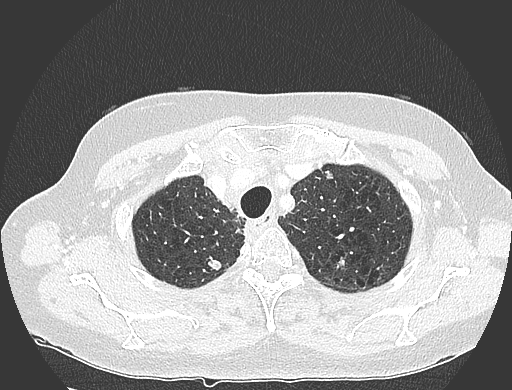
CT of the chest with intravenous contrast, transverse slice, lung window settings.
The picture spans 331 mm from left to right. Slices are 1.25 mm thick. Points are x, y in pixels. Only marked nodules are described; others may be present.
This slice shows three pulmonary nodules. (1) 0.6 x 0.4 cm nodule in the right upper lung, posterior, at (216, 265). (2) 0.5 x 0.4 cm nodule in the left upper lung, anterior, at (330, 176). (3) Nodule, 0.4 x 0.4 cm, in the upper zone of the left lung, posterior, away from the chest wall, at (342, 263).